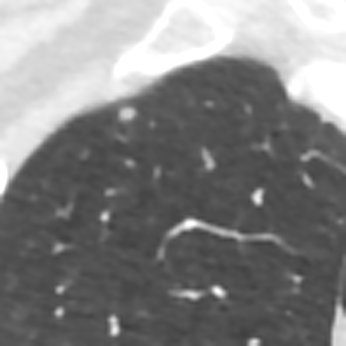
Thoracic CT, magnified transverse slice, lung window.
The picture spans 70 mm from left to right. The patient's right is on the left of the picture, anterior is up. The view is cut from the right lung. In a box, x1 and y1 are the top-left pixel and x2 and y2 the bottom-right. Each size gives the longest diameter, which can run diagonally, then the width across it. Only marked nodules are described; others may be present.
Lung nodule in the right lung, about 0.3 x 0.3 cm. It lies within x1=120 y1=108 x2=134 y2=121.